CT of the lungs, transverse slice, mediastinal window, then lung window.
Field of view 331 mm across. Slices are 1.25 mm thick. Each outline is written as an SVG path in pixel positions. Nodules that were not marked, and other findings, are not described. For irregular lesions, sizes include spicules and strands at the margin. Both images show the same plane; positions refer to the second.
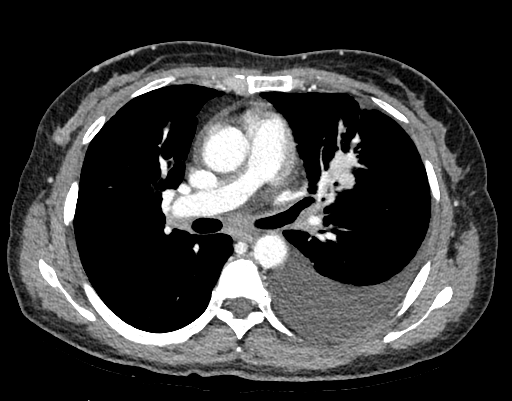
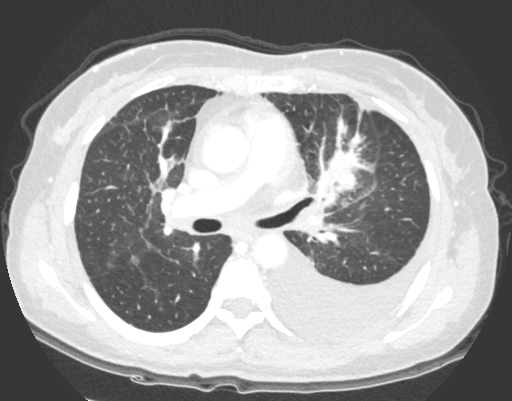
There is a lobulated or irregular solid mass in the left lung, measuring about 53 by 32 mm. It is of uniform soft-tissue density and hides the vessels within it. On the soft-tissue window it remains visible, about 110 HU. Its outline runs through M341 119L338 149L327 168L320 150L317 193L331 200L337 191L355 186L354 168L367 170L358 161V133L349 149H342L346 128Z.